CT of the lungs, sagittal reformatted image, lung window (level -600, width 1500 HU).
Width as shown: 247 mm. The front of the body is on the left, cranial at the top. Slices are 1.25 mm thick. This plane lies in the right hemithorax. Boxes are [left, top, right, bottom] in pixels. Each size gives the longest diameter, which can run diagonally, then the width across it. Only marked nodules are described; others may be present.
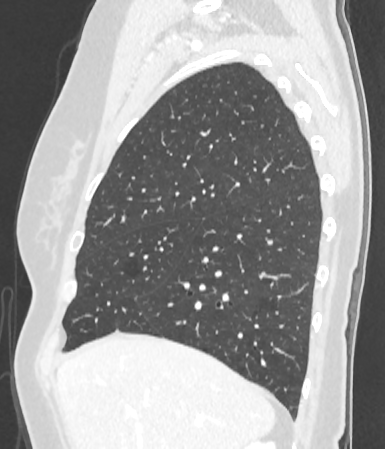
- Findings: There is a nodule in the right mid lung, posteriorly, measuring about 5 mm.
- Position: [267, 239, 273, 244].
- Impression: Nodule in the right mid lung, 5 mm.